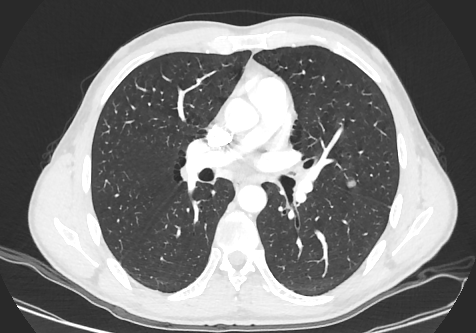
Chest CT, axial image, lung window (level -550, width 1400 HU).
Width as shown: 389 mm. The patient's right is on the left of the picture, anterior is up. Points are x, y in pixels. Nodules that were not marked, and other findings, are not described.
- Findings: Solid nodule in the mid zone of the left lung, about 8 by 6 mm. This slice passes near its upper edge.
- Position: (351, 184).